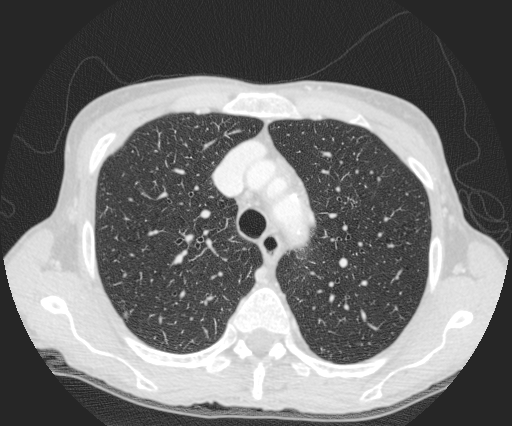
CT of the lungs, whole-chest slice followed by magnified views.
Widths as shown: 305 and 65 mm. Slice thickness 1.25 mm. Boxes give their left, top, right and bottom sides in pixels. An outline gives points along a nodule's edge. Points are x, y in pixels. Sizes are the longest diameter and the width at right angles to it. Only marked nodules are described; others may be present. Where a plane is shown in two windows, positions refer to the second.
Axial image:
This slice shows a pulmonary nodule of about 5 mm in the right upper zone, posterior, against the costal pleura. It lies within left=123, top=311, right=129, bottom=319.
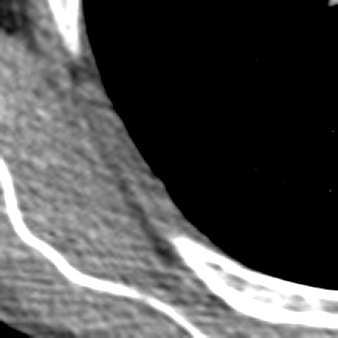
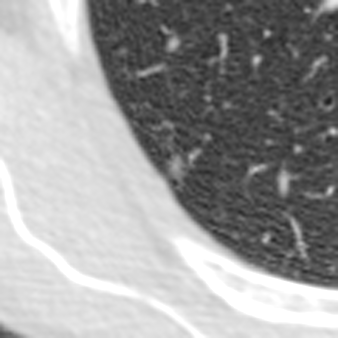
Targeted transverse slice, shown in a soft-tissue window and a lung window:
This slice shows a pulmonary nodule of about 5 mm in the right upper zone, in contact with the chest wall pleura. Its outline runs through (175, 155) (168, 172) (175, 182) (188, 178) (185, 160).
IMPRESSION: Pulmonary nodule in the right upper lung. It has a volume of about 51 mm³ and a craniocaudal extent of 4 mm.